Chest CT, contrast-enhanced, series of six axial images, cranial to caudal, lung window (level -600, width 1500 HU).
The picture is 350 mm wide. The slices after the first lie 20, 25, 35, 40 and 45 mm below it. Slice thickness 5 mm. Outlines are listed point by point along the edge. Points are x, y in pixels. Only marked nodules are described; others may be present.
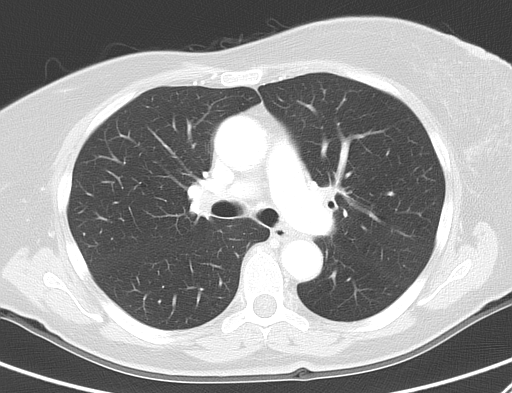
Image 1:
No marked nodule on this slice.
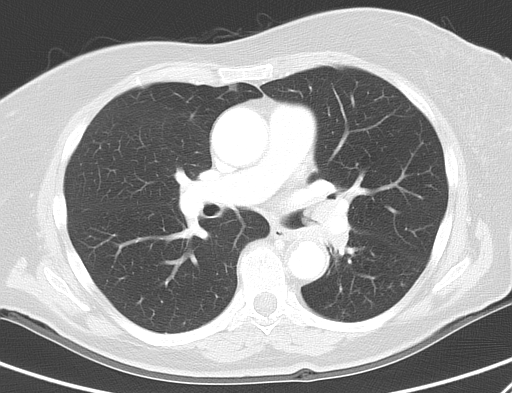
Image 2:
Solid mass in the left lung, about 33 by 16 mm. Its outline runs through (341, 196) (324, 200) (306, 208) (304, 210) (304, 215) (302, 219) (303, 224) (312, 225) (328, 220) (333, 215).
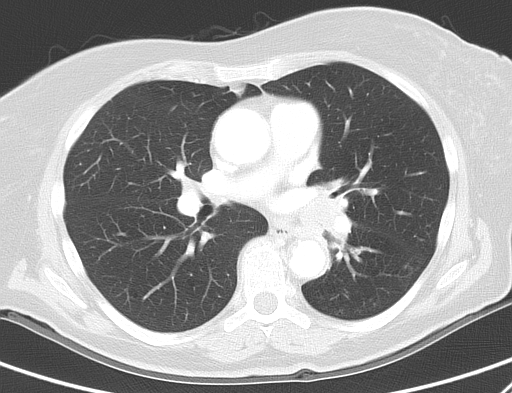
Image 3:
It measures about 30 by 21 mm on this slice. Its edge follows (300, 211) (300, 219) (303, 222) (313, 221) (323, 227) (331, 226) (335, 218) (340, 214) (338, 209) (339, 199) (336, 201) (330, 199) (315, 200).
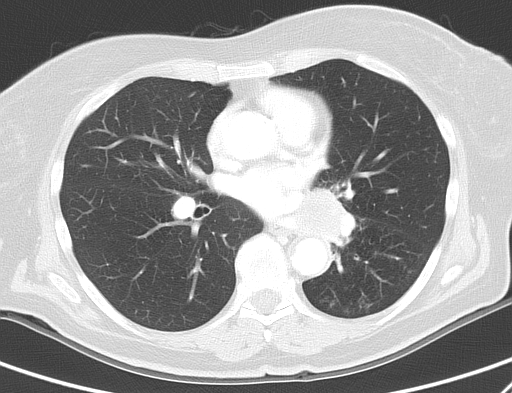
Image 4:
It measures about 39 by 35 mm on this slice. Its edge follows (312, 189) (307, 192) (300, 205) (293, 214) (299, 225) (299, 230) (302, 234) (318, 236) (328, 240) (337, 240) (340, 225) (346, 215) (346, 212) (329, 190) (326, 188).
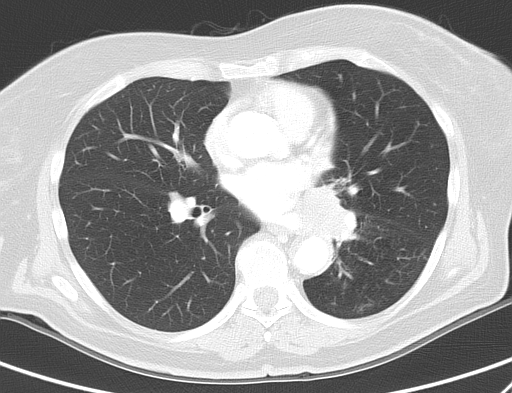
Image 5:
About 42 by 38 mm here. This is its widest level. Its outline runs through (335, 184) (311, 190) (301, 198) (297, 206) (301, 221) (300, 233) (330, 237) (341, 234) (345, 230) (344, 218) (349, 212) (340, 206) (340, 201) (334, 196) (339, 193) (333, 188).
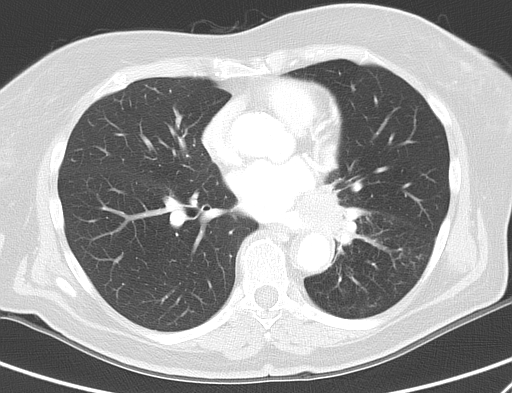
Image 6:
The mass measures about 42 by 37 mm here. It is of uniform soft-tissue density and hides the vessels within it. Its outline runs through (333, 183) (308, 191) (298, 202) (296, 210) (305, 228) (337, 239) (342, 234) (350, 235) (347, 226) (350, 218) (338, 205) (339, 190) (333, 188).
IMPRESSION: Solid mass in the left lung, up to 42 mm on these images.